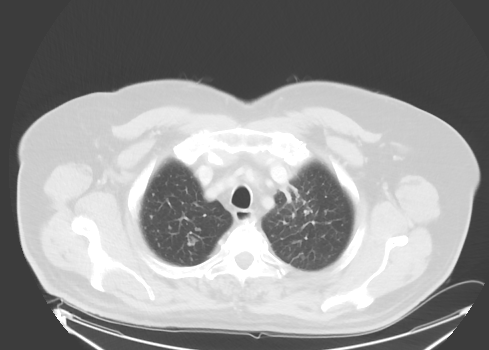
Chest CT, contrast-enhanced, axial slice, lung window.
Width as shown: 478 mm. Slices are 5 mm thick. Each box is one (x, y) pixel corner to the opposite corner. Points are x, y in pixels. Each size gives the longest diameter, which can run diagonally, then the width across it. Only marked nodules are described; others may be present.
{"findings": "There are eight pulmonary nodules on this slice. (1) Pulmonary nodule, 3 mm, in the upper zone of the right lung, close to the pleura, at (144, 227). (2) Pulmonary nodule, 4 mm, in the right upper zone, at (151, 216). (3) 4 mm pulmonary nodule in the upper zone of the right lung, close to the pleura, at (153, 195). (4) 4 x 2 mm pulmonary nodule in the right upper lung, anterior, subpleural, at (159, 176). (5) Pulmonary nodule, 4 mm, in the right upper zone, away from the chest wall, at (169, 227). (6) 12 x 10 mm pulmonary nodule in the right upper lung, posteriorly, surrounded by aerated lung, within (187, 236) to (198, 245). (7) 7 x 5 mm pulmonary nodule in the upper zone of the right lung, away from the chest wall, within (194, 227) to (201, 232). (8) 5 mm pulmonary nodule in the left upper zone, surrounded by aerated lung, at (307, 212).", "impression": "Eight pulmonary nodules in both lungs, the largest 12 mm on this slice."}